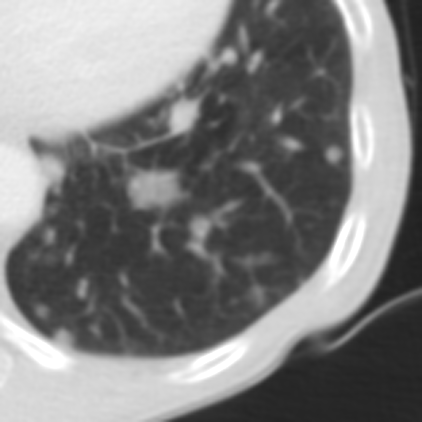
CT of the lungs, series of four magnified axial images, cranial to caudal, lung window (level -450, width 1500 HU).
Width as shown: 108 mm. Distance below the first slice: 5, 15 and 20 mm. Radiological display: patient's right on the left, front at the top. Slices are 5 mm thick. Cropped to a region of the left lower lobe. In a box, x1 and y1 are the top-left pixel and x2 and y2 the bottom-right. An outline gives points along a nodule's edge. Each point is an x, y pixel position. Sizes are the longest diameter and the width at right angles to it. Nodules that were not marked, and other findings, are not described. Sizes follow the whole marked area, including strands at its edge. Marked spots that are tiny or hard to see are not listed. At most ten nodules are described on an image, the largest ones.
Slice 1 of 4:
At least seven nodules are seen on this slice. (1) 0.5 x 0.4 cm lung nodule in the left lung, subpleural, within x1=35 y1=300 x2=50 y2=321. (2) 0.6 x 0.4 cm lung nodule in the left lung, within x1=46 y1=223 x2=58 y2=245. (3) Lung nodule, 1.1 x 0.7 cm, in the left lung, within x1=43 y1=152 x2=69 y2=194. (4) 0.7 x 0.5 cm lung nodule in the left lung, abutting the pleura, within x1=52 y1=327 x2=75 y2=348. (5) Solid lung nodule, 1.6 x 1.0 cm, in the left lower lobe, within x1=127 y1=170 x2=188 y2=207. (6) 1.4 x 0.8 cm lung nodule in the left lung, within x1=170 y1=95 x2=205 y2=138. (7) Lung nodule, 0.5 x 0.5 cm, in the left lung, close to the pleura, within x1=327 y1=146 x2=345 y2=164.
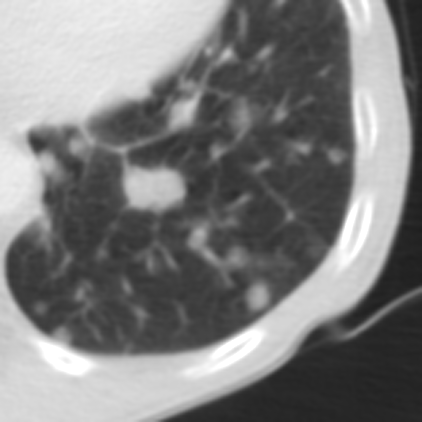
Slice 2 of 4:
This slice shows many nodules. (1) Lung nodule, 0.8 x 0.5 cm, in the left lung, within x1=38 y1=152 x2=64 y2=182. (2) Lung nodule, 0.6 x 0.5 cm, in the left lung, within x1=68 y1=135 x2=87 y2=159. (3) Solid lung nodule, 1.8 x 1.2 cm, in the left lower lobe, away from the chest wall, within x1=122 y1=169 x2=187 y2=207. (4) Lung nodule, 1.3 x 0.6 cm, in the left lung, within x1=165 y1=95 x2=199 y2=134. (5) 0.7 x 0.6 cm lung nodule in the left lung, within x1=187 y1=227 x2=209 y2=250. (6) Lung nodule, 0.5 x 0.4 cm, in the left lung, surrounded by aerated lung, within x1=209 y1=144 x2=226 y2=161. (7) Lung nodule, 0.8 x 0.6 cm, in the left lung, within x1=228 y1=100 x2=253 y2=130. (8) Lung nodule, 0.9 x 0.7 cm, in the left lung, within x1=243 y1=284 x2=270 y2=313. (9) 0.5 x 0.4 cm lung nodule in the left lung, surrounded by aerated lung, within x1=271 y1=108 x2=291 y2=123. (10) Lung nodule, 0.5 x 0.4 cm, in the left lung, close to the pleura, within x1=327 y1=149 x2=345 y2=164.
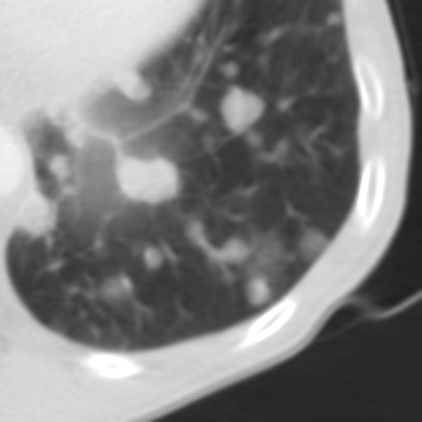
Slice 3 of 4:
Numerous pulmonary nodules are seen on this slice. (1) 1.1 x 0.9 cm lung nodule in the left lung, against the costal pleura, within x1=19 y1=195 x2=56 y2=234. (2) Lung nodule, 1.0 x 0.8 cm, in the left lung, within x1=100 y1=279 x2=133 y2=307. (3) Lung nodule, 1.0 x 1.0 cm, in the left lung, within x1=122 y1=70 x2=158 y2=107. (4) 1.9 x 1.4 cm solid lung nodule in the left lower lobe, surrounded by aerated lung, within x1=116 y1=157 x2=178 y2=207. (5) Lung nodule, 0.7 x 0.6 cm, in the left lung, within x1=143 y1=246 x2=161 y2=272. (6) Cluster of touching nodules or irregular nodule, 1.9 x 0.9 cm, in the left lung, outline 187,225 189,239 214,261 248,268 251,252 247,243 239,238 228,238 215,246 205,239 201,222. (7) 1.6 x 1.2 cm cluster of touching nodules or irregular nodule in the left lung, surrounded by aerated lung, within x1=219 y1=89 x2=264 y2=145. (8) 0.8 x 0.8 cm lung nodule in the left lung, within x1=246 y1=280 x2=272 y2=307. (9) Lung nodule, 1.0 x 0.9 cm, in the left lung, within x1=257 y1=238 x2=293 y2=275. (10) 0.8 x 0.7 cm lung nodule in the left lung, within x1=306 y1=230 x2=332 y2=259.
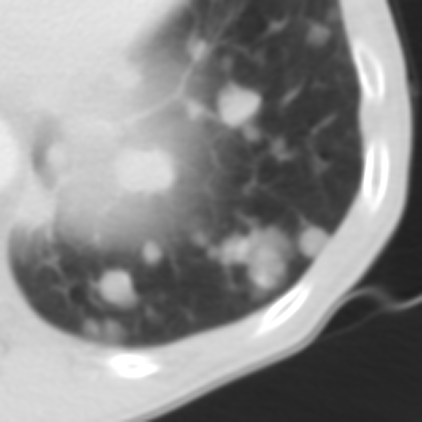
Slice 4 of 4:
This slice shows many lesions. (1) Lung nodule, 0.6 x 0.5 cm, in the left lung, within x1=49 y1=146 x2=67 y2=164. (2) 1.2 x 0.7 cm lung nodule in the left lung, against the costal pleura, within x1=84 y1=319 x2=129 y2=343. (3) Lung nodule, 1.2 x 0.9 cm, in the left lung, within x1=97 y1=273 x2=139 y2=310. (4) 0.6 x 0.4 cm lung nodule in the left lung, within x1=119 y1=70 x2=140 y2=91. (5) Solid lung nodule, 1.6 x 1.4 cm, in the left lower lobe, surrounded by aerated lung, within x1=112 y1=149 x2=172 y2=199. (6) 0.7 x 0.6 cm lung nodule in the left lung, within x1=142 y1=242 x2=166 y2=270. (7) 0.6 x 0.4 cm lung nodule in the left lung, within x1=185 y1=100 x2=202 y2=126. (8) 1.7 x 1.1 cm lung nodule in the left lung, away from the chest wall, within x1=219 y1=84 x2=261 y2=142. (9) 3.5 x 1.8 cm irregular mass or group of merging nodules in the left lung, within x1=195 y1=227 x2=332 y2=297. (10) 0.9 x 0.8 cm lung nodule in the left lung, against the costal pleura, within x1=301 y1=22 x2=332 y2=48.
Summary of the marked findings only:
Multiple pulmonary lesions in the left lung.